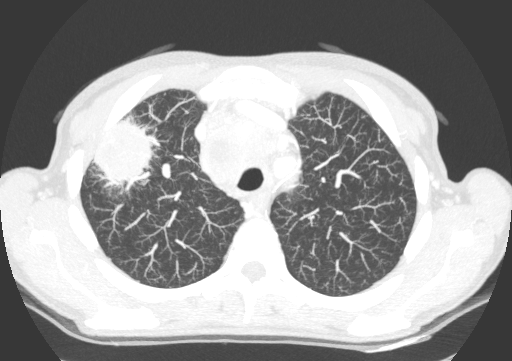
Thoracic CT with intravenous contrast, axial MIP over 10 mm, lung window.
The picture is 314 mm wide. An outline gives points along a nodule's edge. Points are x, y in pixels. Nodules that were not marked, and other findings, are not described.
On this image: Solid mass in the right upper zone, about 43 x 38 mm. Outline: 128,119 108,124 96,143 98,145 93,158 112,185 115,181 121,183 126,180 126,189 140,179 151,153 151,137 144,133 144,129 129,124.
IMPRESSION: Upper zone of the right lung: solid mass, 43 mm.